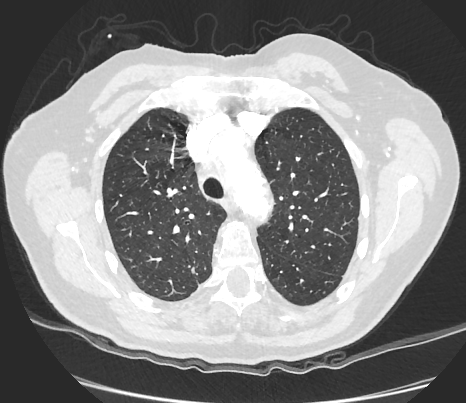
Thoracic CT, axial image, lung window.
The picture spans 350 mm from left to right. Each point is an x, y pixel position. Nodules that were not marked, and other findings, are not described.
Description: There is a lung nodule in the right upper zone, posterior, measuring about 5 x 3 mm. It lies at (193, 269).